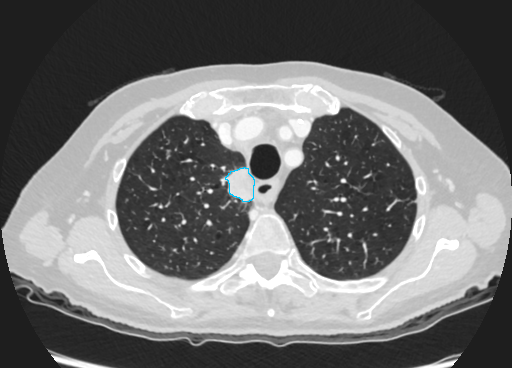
CT of the chest with intravenous contrast, axial slice, lung window settings.
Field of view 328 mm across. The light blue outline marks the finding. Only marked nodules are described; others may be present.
Solid nodule in the right upper lobe, abutting the mediastinal or hilar structures, about 22 by 18 mm.